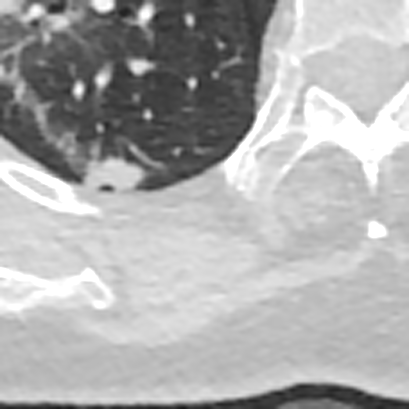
CT of the chest, series of five enlarged axial images, cranial to caudal, lung window (level -450, width 1500 HU).
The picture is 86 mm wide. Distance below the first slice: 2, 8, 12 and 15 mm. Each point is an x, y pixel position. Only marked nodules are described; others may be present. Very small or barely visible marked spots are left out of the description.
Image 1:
This slice shows a solid nodule of about 1.4 x 0.8 cm in the lung, in contact with the chest wall pleura.
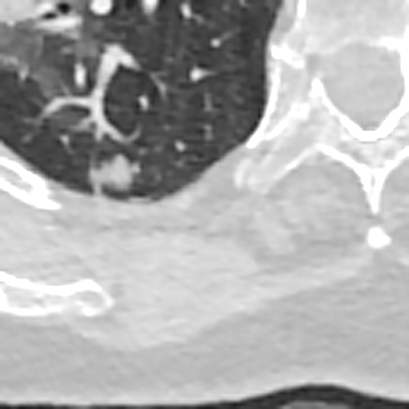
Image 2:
A solid nodule is seen in the lung, abutting the pleura; it measures about 1.1 x 0.8 cm on this slice.
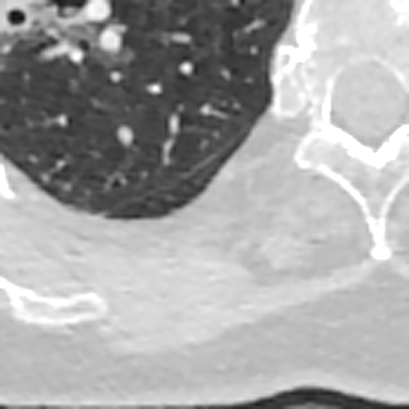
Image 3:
This slice shows a solid nodule of about 0.4 x 0.4 cm in the lung. Position: (127, 137).
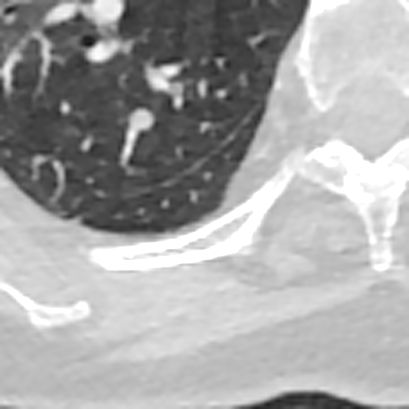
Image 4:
This slice shows a solid nodule of about 0.6 x 0.6 cm in the lung. Position: (144, 122).
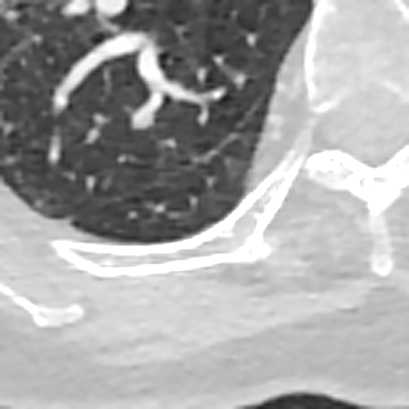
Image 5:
There is a solid nodule in the lung, measuring about 0.5 x 0.4 cm. Position: (143, 118).
IMPRESSION: Solid nodule in the lung, up to 1.4 cm on these images.